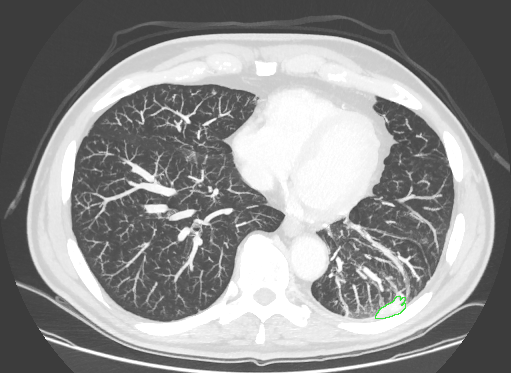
Thoracic CT with intravenous contrast, axial maximum intensity projection, 9 mm slab, lung window.
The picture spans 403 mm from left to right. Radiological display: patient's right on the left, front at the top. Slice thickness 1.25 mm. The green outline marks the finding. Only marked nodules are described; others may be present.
Description: This projection shows a solid lesion of about 2.7 x 1.1 cm in the left basal zone, posteriorly.